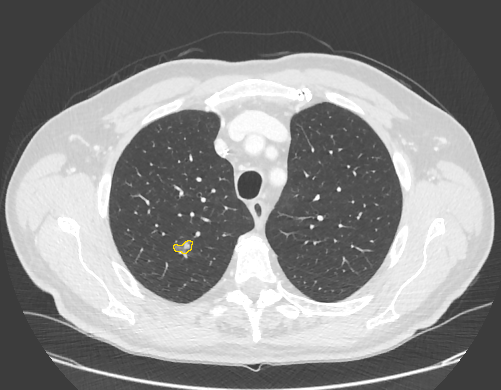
CT of the chest with intravenous contrast, axial slice at the level of the upper lung zones, lung window settings.
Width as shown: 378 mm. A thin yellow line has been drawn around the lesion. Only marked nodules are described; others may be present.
This slice shows a part-solid nodule of about 14 by 8 mm in the right upper zone, away from the chest wall. It has both a ground-glass part and a denser solid part.